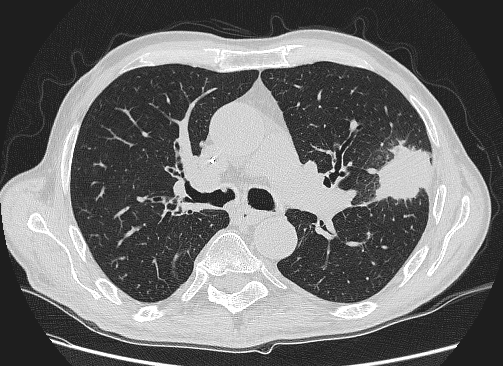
Chest CT, axial slice, lung window.
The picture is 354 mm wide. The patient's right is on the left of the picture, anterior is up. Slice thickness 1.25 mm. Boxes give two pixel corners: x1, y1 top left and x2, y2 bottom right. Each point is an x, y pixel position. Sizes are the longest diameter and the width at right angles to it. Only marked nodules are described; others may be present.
Findings: This slice shows two pulmonary lesions. (1) 0.6 x 0.4 cm lung nodule in the left lung, posteriorly, surrounded by aerated lung, at (369, 234). (2) 5.0 x 3.8 cm solid lung mass in the left lung, in contact with the chest wall pleura, within x1=375 y1=146 x2=433 y2=201.
Summary: Two pulmonary lesions in the left lung, the largest 5.0 cm on this slice.